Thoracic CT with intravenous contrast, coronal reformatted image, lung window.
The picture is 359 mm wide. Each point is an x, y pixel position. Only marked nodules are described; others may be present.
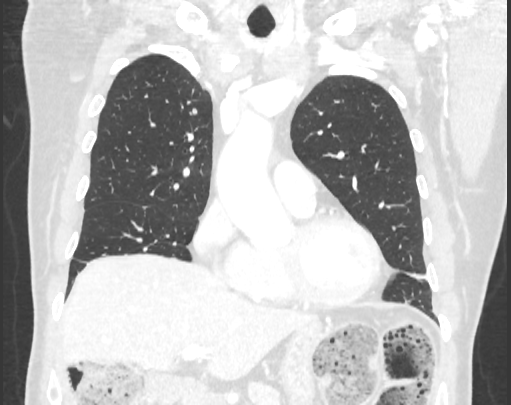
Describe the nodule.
This plane shows a nodule of about 0.5 x 0.4 cm in the right upper lobe.
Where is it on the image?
Location on the image: (195, 112).